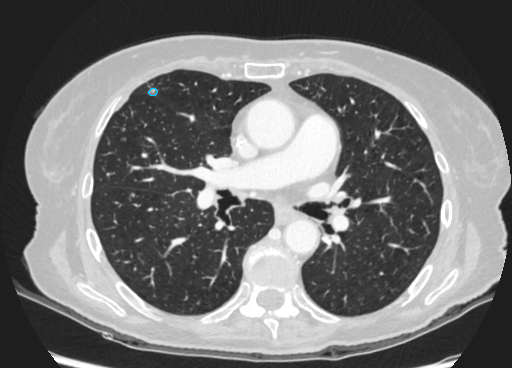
CT of the lungs, axial image at the level of the middle lung zones, lung window settings.
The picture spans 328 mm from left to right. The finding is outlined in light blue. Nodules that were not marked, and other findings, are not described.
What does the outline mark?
A nodule is seen in the right mid lung, anteriorly, subpleural; it measures about 0.5 x 0.4 cm on this slice.
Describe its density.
It lies about 5 mm from the chest wall pleura.